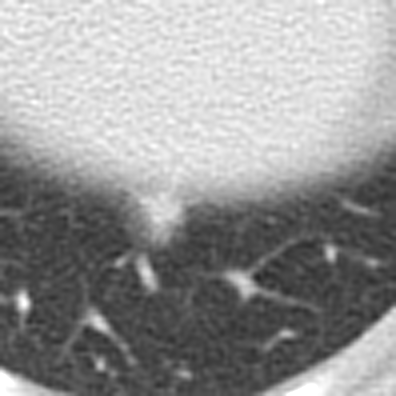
CT of the chest, axial slice, magnified, lung window settings.
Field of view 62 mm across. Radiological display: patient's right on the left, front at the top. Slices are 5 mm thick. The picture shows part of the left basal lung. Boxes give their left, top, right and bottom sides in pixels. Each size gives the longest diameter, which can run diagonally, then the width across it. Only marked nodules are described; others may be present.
This slice shows a solid nodule of about 0.9 x 0.7 cm in the left basal lung. It lies within left=136, top=204, right=187, bottom=247.